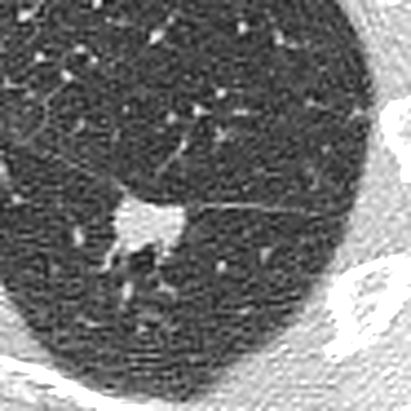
Chest CT, transverse slice, magnified, lung window.
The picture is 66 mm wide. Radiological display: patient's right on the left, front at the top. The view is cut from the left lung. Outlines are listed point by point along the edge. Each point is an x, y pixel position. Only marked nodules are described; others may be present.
On this image: This slice shows a solid pulmonary nodule of about 12 x 12 mm in the left lung, surrounded by aerated lung. It is of uniform soft-tissue density and hides the vessels within it. Outline: 125,195 115,210 115,235 124,253 152,247 166,259 187,213 136,192.
Summary: Solid pulmonary nodule in the left lung, 12 mm.